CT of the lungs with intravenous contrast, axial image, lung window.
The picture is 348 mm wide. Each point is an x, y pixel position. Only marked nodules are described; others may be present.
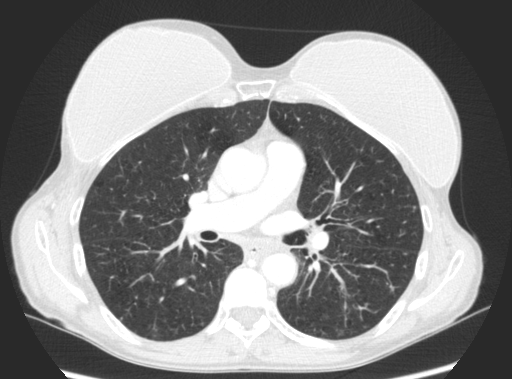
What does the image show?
A nodule is seen in the right mid lung, posterior; it measures about 3 mm on this slice.
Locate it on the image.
Location on the image: (122, 318).